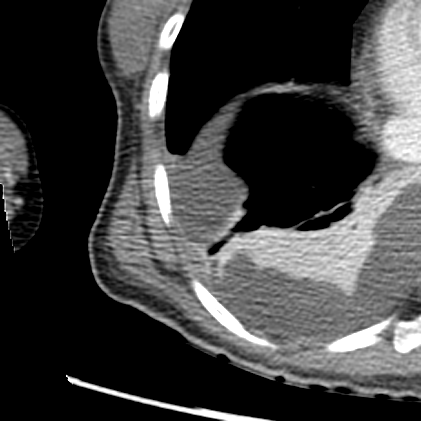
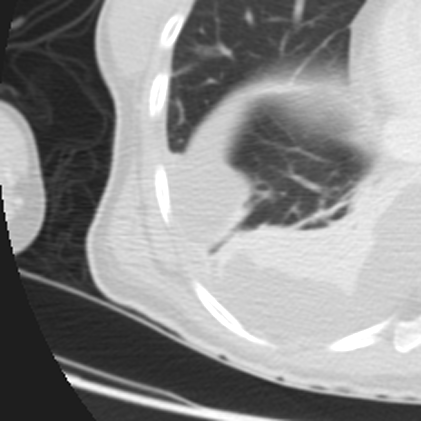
Chest CT, magnified axial image, shown in a soft-tissue window and a lung window.
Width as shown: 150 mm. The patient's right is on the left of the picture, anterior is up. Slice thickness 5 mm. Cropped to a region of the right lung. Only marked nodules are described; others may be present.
Description: This slice shows a solid lesion of about 44 x 28 mm in the right lung. It is of uniform soft-tissue density and hides the vessels within it. It is of soft-tissue attenuation, about 20 HU.
Summary: Solid lesion in the right lung, 44 mm.